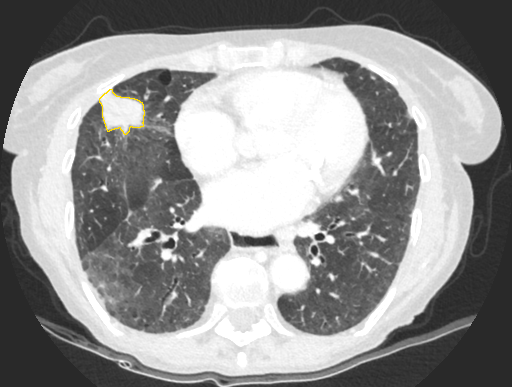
CT of the lungs with intravenous contrast, axial image, lung window (level -550, width 1400 HU).
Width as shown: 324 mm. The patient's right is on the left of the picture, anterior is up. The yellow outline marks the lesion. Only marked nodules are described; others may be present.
A solid lung mass is seen in the right lung, anteriorly; it measures about 3.2 x 2.6 cm on this slice.